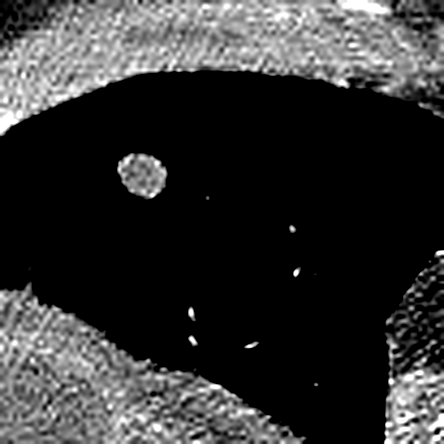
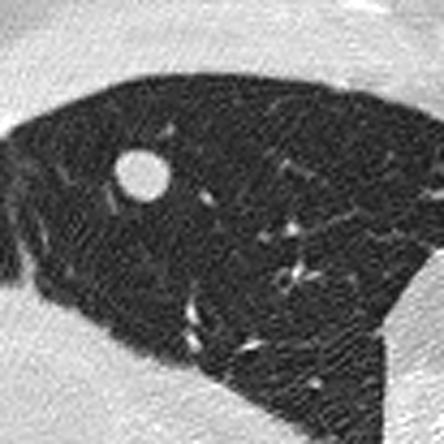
CT of the chest, several views of one nodule.
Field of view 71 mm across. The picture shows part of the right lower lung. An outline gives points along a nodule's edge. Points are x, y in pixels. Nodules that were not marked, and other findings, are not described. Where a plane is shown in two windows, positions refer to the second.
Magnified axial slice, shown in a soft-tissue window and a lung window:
Solid nodule in the right lower lung, peripheral, about 10 by 9 mm. It is dense throughout, with no ground-glass part. Distance to the pleura is about 10 mm. Its edge follows 121,152 117,183 139,205 153,205 167,191 170,168 143,151.
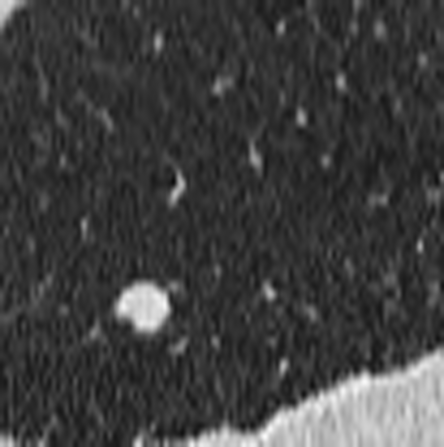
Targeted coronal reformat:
There is a round solid nodule in the lower zone of the right lung, measuring about 9 mm. Its outline runs through 138,282 121,293 117,308 141,336 151,336 163,325 169,307 156,283.
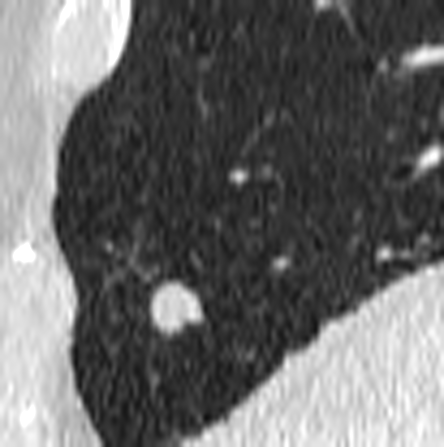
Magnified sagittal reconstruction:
A solid nodule is seen in the lower zone of the right lung; it measures about 9 mm on this plane. Its outline runs through 159,286 152,318 161,335 177,336 188,321 206,319 205,308 186,283.
Summary: Solid nodule in the lower zone of the right lung. It has a volume of about 310 mm³ and a craniocaudal extent of 9 mm.